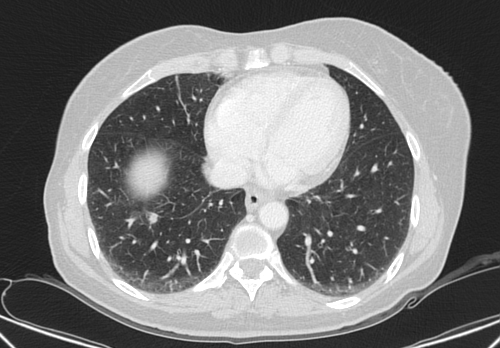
CT of the lungs, contrast-enhanced, transverse slice, lung window (level -450, width 1500 HU).
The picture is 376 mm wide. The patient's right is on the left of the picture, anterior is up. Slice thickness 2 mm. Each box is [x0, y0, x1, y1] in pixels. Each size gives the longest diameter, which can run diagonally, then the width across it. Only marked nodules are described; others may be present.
On this image: Solid nodule in the right lung, about 7 mm. It lies within [149, 215, 156, 223].